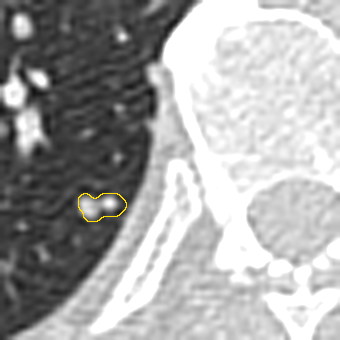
Chest CT, enlarged axial slice, lung window settings.
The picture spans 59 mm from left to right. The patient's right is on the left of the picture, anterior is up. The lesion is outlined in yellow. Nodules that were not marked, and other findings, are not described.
On this image: Nodule in the lung, about 0.8 x 0.5 cm.
Impression: Nodule in the lung, 0.6 cm in average diameter.